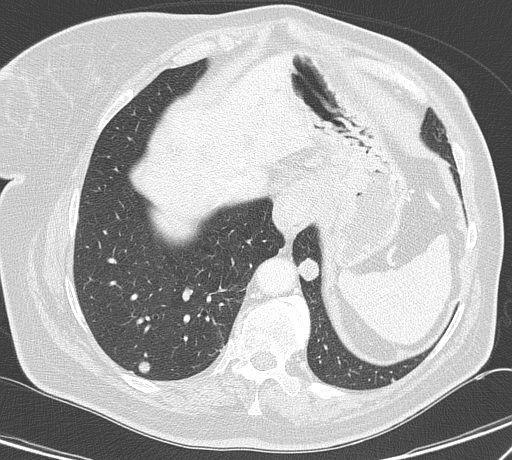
CT of the chest, axial slice, lung window.
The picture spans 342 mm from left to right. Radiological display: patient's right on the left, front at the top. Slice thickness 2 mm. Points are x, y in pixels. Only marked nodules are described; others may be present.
- Findings: There are two pulmonary nodules on this slice. (1) 9 mm solid lung nodule in the basal zone of the right lung, posteriorly, at (144, 367). (2) 16 x 15 mm solid lung nodule in the left basal zone, at (310, 271).
- Impression: Multiple pulmonary nodules in both lungs, up to 16 mm here.